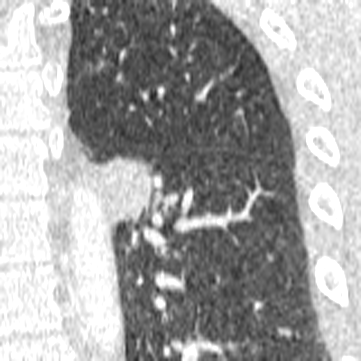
CT of the chest, magnified coronal reformat, lung window.
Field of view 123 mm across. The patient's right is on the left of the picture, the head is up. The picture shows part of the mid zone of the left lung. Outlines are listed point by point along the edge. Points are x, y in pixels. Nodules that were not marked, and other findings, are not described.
Description: A solid nodule is seen in the left mid zone; it measures about 21 x 18 mm on this plane. It is dense throughout, with no ground-glass part. Outline: 111,162 103,174 113,216 135,216 151,197 151,181 146,165 143,162.
Impression: Solid nodule in the left mid lung, 21 mm.